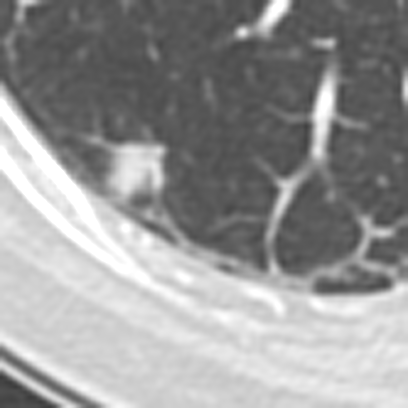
Thoracic CT, series of six magnified axial images, cranial to caudal, lung window.
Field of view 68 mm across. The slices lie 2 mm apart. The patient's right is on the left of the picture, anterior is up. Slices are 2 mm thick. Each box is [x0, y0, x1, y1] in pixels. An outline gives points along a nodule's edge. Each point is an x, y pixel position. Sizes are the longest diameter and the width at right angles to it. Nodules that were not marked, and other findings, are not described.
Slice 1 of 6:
A solid nodule is seen in the lung; it measures about 10 by 8 mm on this slice. Its outline runs through 120,148 113,156 114,185 125,195 140,195 156,174 161,150.
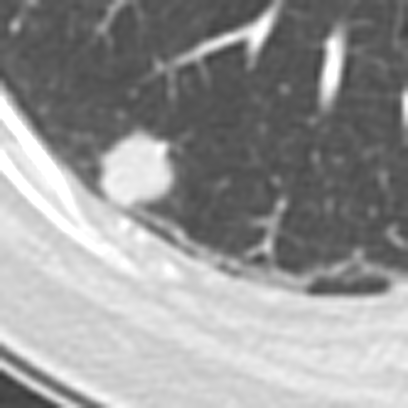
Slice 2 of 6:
There is a solid nodule in the lung, measuring about 12 by 10 mm. It is of uniform soft-tissue density and hides the vessels within it. Outline: 163,148 135,143 115,157 108,171 115,200 130,205 170,185.
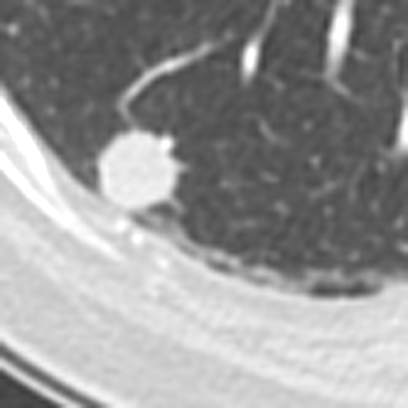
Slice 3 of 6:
This slice shows a solid nodule of about 12 by 12 mm in the lung. Outline: 135,138 105,167 108,192 125,205 159,205 171,193 176,165 156,144.
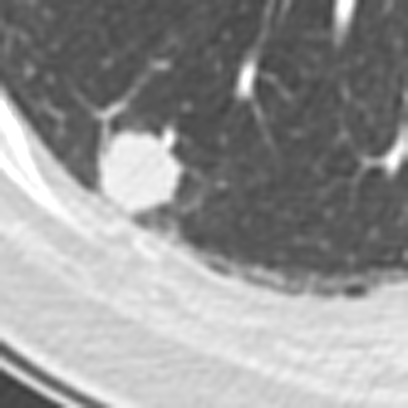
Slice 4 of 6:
A solid nodule is seen in the lung; it measures about 13 by 12 mm on this slice. Outline: 125,138 108,161 114,199 130,210 169,200 176,187 176,165 166,150 144,138.
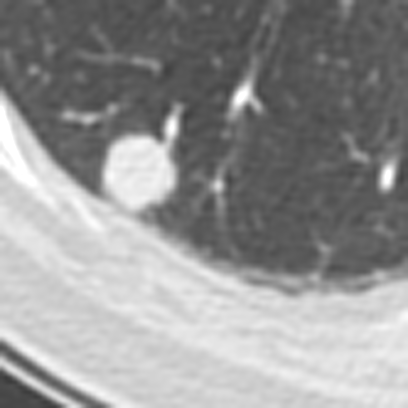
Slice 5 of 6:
A solid nodule is seen in the lung; it measures about 13 by 11 mm on this slice. Its outline runs through 154,138 135,138 118,151 113,187 130,210 161,199 176,183 176,165.
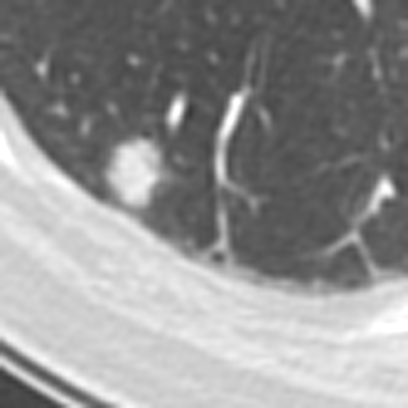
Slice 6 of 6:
There is a solid nodule in the lung, measuring about 10 by 6 mm. This slice passes near its lower edge. Location on the image: [118, 148, 156, 205].
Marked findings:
Solid nodule in the lung. It measures 13 by 12 mm on its widest slice and 12 mm from top to bottom, volume about 940 mm³.